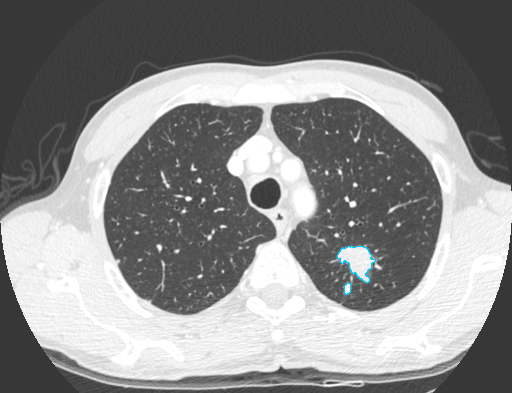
Thoracic CT, transverse slice, lung window (level -600, width 1500 HU).
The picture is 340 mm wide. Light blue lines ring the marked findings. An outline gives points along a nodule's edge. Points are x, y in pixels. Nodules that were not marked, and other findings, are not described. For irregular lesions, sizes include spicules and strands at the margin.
- Findings: Two nodules are seen on this slice. (1) Solid nodule, 0.6 x 0.4 cm, in the left upper zone, posterior, peripheral, at (347, 288). (2) Solid nodule, 2.7 x 1.8 cm, in the upper zone of the left lung, posterior, away from the chest wall, outline (342, 249) (338, 255) (341, 261) (344, 259) (348, 261) (352, 271) (355, 271) (367, 281) (368, 278) (364, 273) (374, 260) (369, 258) (370, 255) (367, 250) (362, 247).
- Impression: Two pulmonary nodules in the left lung, the largest 2.7 cm on this slice.